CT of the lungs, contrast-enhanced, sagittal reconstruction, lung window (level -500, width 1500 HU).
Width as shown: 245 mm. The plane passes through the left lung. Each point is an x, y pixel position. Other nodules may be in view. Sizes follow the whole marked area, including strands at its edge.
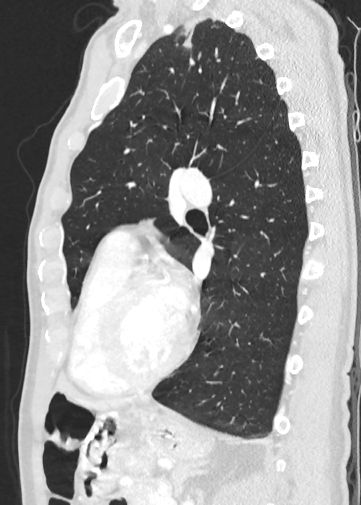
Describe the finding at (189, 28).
Lobulated or irregular solid nodule in the left upper lobe, about 18 x 8 mm. It is of uniform soft-tissue density and hides the vessels within it.